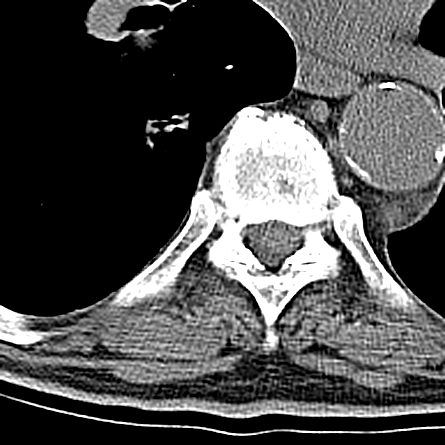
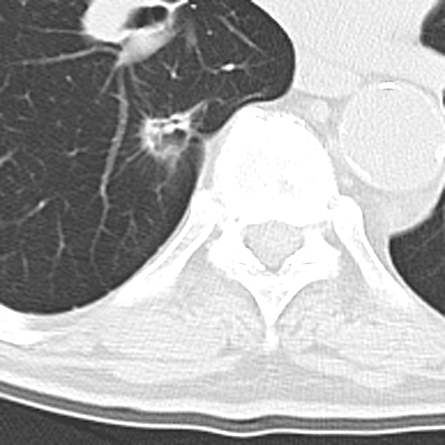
Chest CT, targeted axial slice, shown in a soft-tissue window and a lung window.
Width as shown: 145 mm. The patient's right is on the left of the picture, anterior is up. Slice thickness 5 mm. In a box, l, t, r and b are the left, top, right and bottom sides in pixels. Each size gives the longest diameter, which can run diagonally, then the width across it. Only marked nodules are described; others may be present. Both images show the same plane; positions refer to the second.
FINDINGS: There is a nodule in the lung, measuring about 20 by 17 mm. A small air space lies inside it, an air bronchogram or a cavity. Position: l=138, t=111, r=190, b=160.
IMPRESSION: 20 mm nodule in the lung.